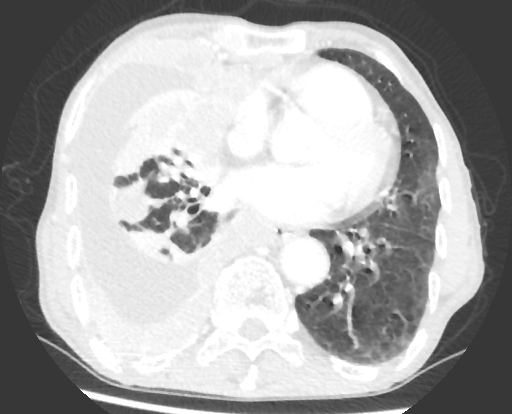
Chest CT, axial image at the level of the lower lung zones, lung window (level -600, width 1500 HU).
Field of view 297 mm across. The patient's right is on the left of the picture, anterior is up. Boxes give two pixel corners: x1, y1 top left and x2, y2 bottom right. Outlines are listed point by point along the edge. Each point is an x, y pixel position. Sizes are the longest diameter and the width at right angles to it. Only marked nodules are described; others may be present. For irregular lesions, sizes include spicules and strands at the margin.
Description: There are two pulmonary lesions on this slice. (1) Solid lesion, 3.0 x 2.9 cm, in the right lower lung, within x1=114 y1=177 x2=163 y2=223. (2) 4.8 x 1.6 cm solid lesion in the right lower zone, outline 173,119 149,130 136,139 125,150 119,161 115,178 117,176 130,174 139,170 145,162 160,154 171,134.
Summary: Two pulmonary lesions in the right lung, the largest 4.8 cm on this slice.